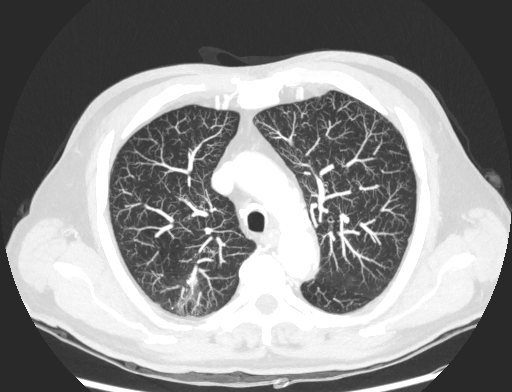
Thoracic CT, contrast-enhanced, 12 mm axial MIP, lung window settings.
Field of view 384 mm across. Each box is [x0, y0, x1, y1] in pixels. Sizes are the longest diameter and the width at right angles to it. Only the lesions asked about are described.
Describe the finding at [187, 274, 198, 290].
Solid pulmonary nodule in the upper zone of the right lung, posteriorly, about 13 by 8 mm.